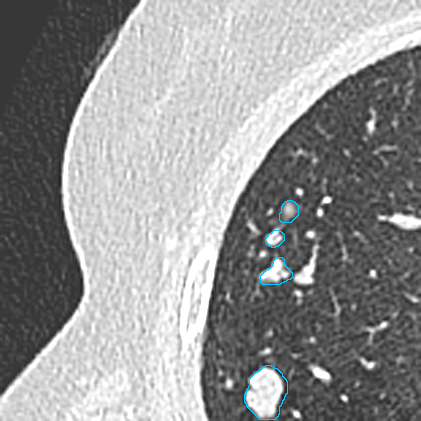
CT of the chest, magnified transverse slice, lung window settings.
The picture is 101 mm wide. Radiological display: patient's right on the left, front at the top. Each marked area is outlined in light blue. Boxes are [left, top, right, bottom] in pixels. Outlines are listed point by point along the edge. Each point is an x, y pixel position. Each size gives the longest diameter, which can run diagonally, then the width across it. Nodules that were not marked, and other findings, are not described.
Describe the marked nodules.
Four nodules are seen on this slice. (1) 12 by 9 mm nodule, peripheral, outline 266,367 251,379 246,401 260,417 274,417 285,392 285,382 276,370. (2) Solid nodule, 4 mm, within [267, 232, 282, 245]. (3) 7 by 5 mm solid nodule, outline 281,259 262,276 263,282 279,282 290,276. (4) Solid nodule, 5 mm, outline 293,203 284,205 282,220 290,220 296,214.